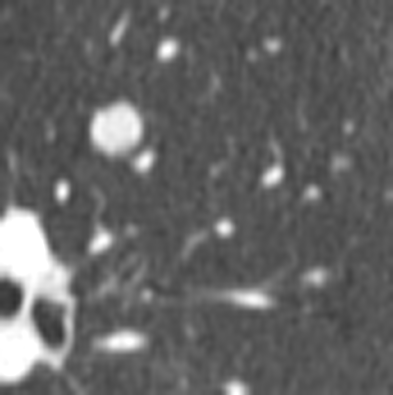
Chest CT, magnified sagittal reformatted image, lung window (level -600, width 1500 HU).
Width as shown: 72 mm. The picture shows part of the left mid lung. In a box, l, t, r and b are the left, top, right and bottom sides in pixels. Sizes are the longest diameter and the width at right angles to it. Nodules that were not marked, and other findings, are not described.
{"findings": "Solid pulmonary nodule in the left mid lung, about 1.1 x 1.0 cm.", "appearance": "It is of uniform soft-tissue density and hides the vessels within it.", "position": "l=92, t=99, r=145, b=158.", "impression": "Mid zone of the left lung: solid pulmonary nodule, 1.1 cm."}